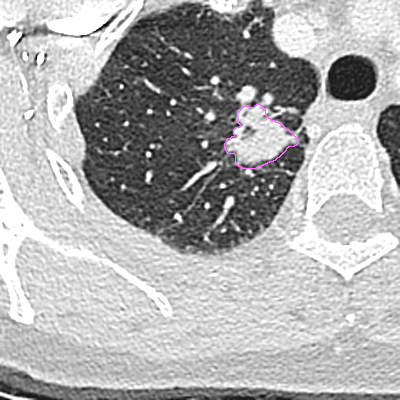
CT of the chest, transverse slice, magnified, lung window settings.
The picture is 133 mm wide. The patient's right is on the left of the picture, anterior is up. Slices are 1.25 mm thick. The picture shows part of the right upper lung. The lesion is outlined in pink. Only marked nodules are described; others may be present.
FINDINGS: There is a solid lung nodule in the right upper lung, measuring about 2.4 x 2.0 cm.